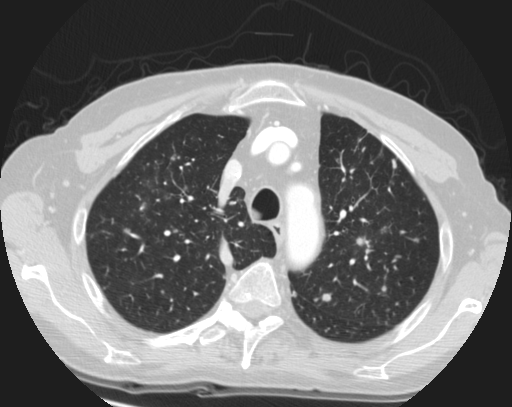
Thoracic CT, contrast-enhanced, transverse slice, lung window (level -450, width 1500 HU).
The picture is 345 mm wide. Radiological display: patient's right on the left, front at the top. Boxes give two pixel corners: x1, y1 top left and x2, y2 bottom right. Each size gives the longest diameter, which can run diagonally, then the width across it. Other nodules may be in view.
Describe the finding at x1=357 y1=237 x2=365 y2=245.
Nodule in the upper zone of the left lung, about 6 mm.
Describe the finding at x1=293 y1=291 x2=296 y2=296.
Nodule in the left upper zone, posteriorly, about 4 mm.
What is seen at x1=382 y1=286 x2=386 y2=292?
Nodule in the upper zone of the left lung, posterior, surrounded by aerated lung, about 5 mm.